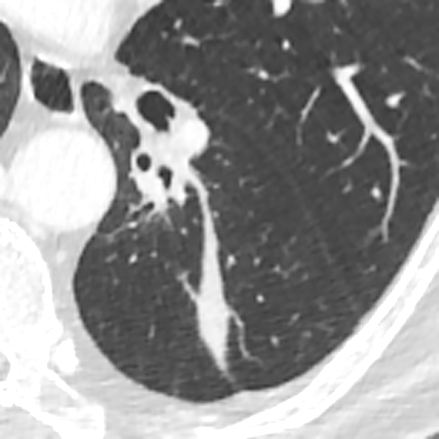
Chest CT, series of seven enlarged axial images, cranial to caudal, lung window (level -600, width 1500 HU).
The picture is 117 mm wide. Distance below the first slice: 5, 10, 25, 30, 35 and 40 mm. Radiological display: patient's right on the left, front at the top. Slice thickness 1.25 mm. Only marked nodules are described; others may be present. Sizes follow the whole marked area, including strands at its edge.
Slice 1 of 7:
This slice shows a band-like opacity of about 36 x 7 mm in the lung. It is larger on the slices below.
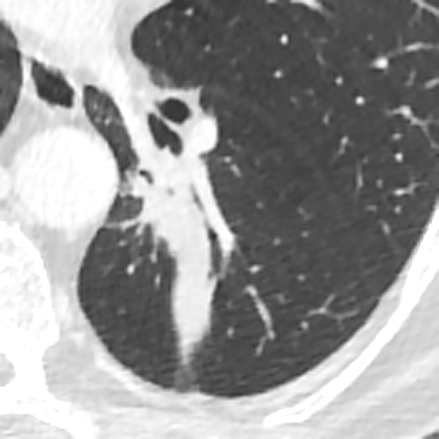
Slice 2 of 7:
It measures about 43 x 15 mm on this slice.
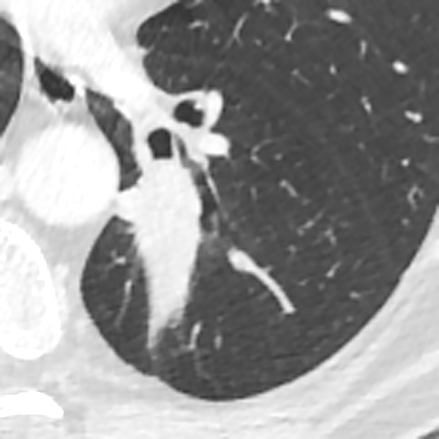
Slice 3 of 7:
It measures about 46 x 21 mm on this slice. It is dense throughout, with no ground-glass part.
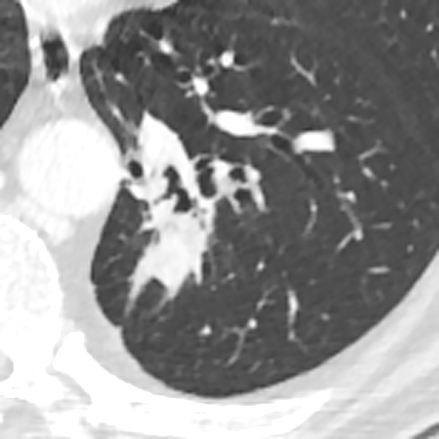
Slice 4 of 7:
It measures about 22 x 15 mm on this slice. It is larger on the slices above.
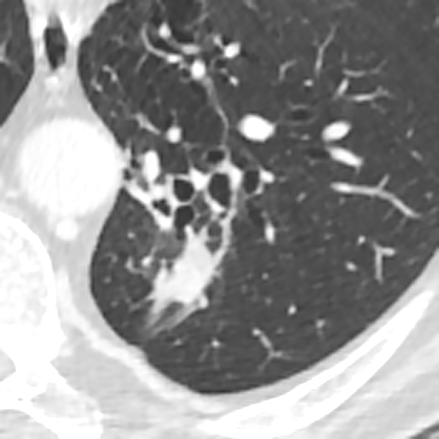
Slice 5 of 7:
At this level it is about 18 x 10 mm. It is larger on the slices above.
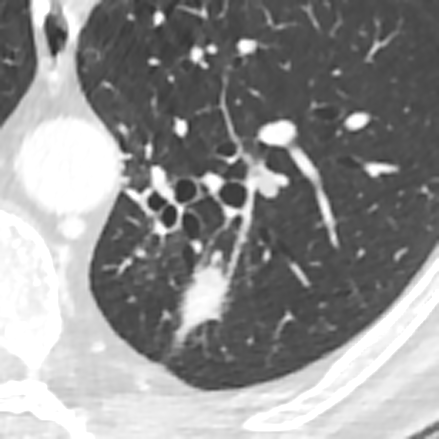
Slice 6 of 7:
The mass measures about 19 x 9 mm here. It is larger on the slices above.
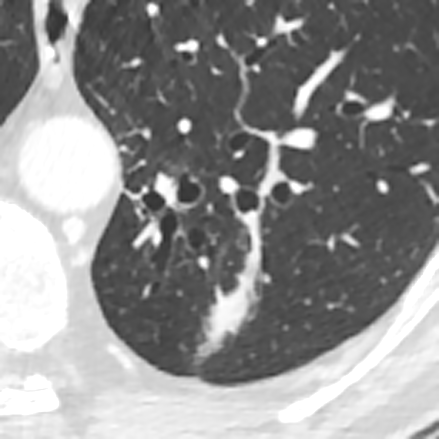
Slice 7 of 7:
About 15 x 7 mm here. It is larger on the slices above.
Impression: Solid mass in the lung. It measures 46 x 21 mm on its widest slice and 44 mm from top to bottom, volume about 12 mL.